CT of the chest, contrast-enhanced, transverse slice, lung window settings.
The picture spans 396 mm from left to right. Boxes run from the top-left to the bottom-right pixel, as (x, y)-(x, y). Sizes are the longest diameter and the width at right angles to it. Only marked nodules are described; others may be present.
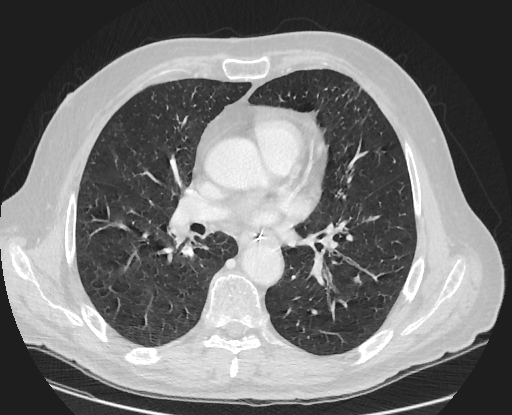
Description: There is a solid pulmonary nodule in the left lung, posteriorly, measuring about 1.2 x 0.8 cm. Its bounding box is (351, 275)-(363, 288).